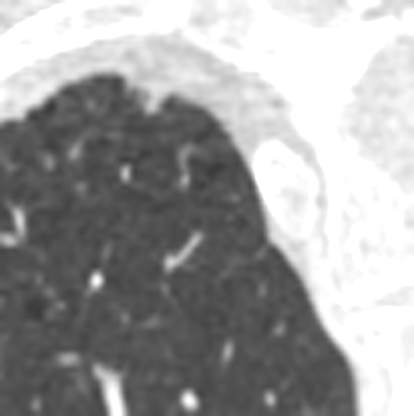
Chest CT, magnified coronal reconstruction, lung window (level -600, width 1500 HU).
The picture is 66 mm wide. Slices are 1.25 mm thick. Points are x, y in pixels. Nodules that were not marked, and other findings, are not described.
Findings: This plane shows a nodule of about 0.3 x 0.2 cm in the lung. Position: (155, 101).